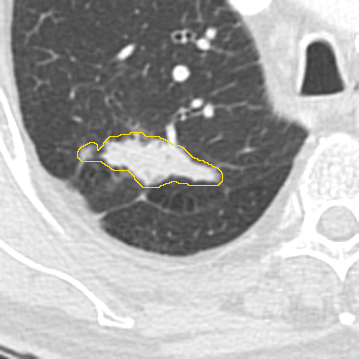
Thoracic CT, magnified transverse slice, lung window settings.
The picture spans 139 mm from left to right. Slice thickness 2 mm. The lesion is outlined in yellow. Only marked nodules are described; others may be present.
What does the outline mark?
This slice shows a mass of about 56 by 19 mm in the lung.